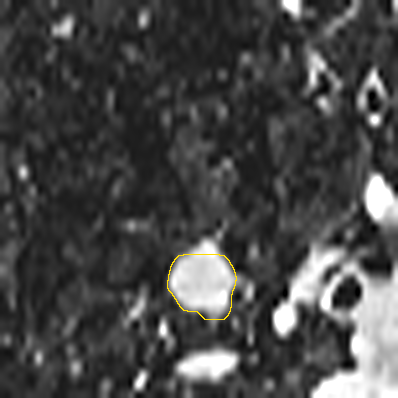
CT of the lungs, coronal reformat, magnified, lung window (level -450, width 1500 HU).
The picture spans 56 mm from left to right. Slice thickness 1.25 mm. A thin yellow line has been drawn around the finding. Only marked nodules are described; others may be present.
Solid nodule in the lung, about 1.0 x 0.9 cm.